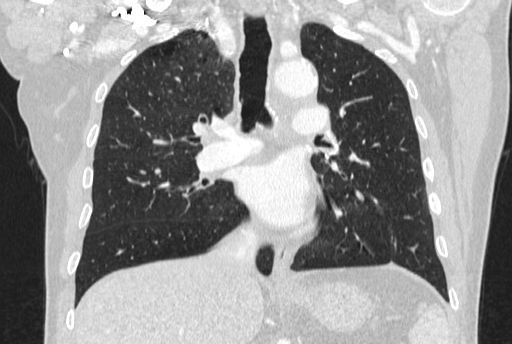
Thoracic CT with intravenous contrast, coronal reformatted image, lung window settings.
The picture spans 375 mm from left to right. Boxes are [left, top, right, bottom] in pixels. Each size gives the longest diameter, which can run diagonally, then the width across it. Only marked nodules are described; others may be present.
- Findings: This plane shows a nodule of about 6 mm in the right mid zone.
- Position: It lies within [155, 168, 161, 174].
- Impression: Right mid zone: nodule, mean diameter 6 mm.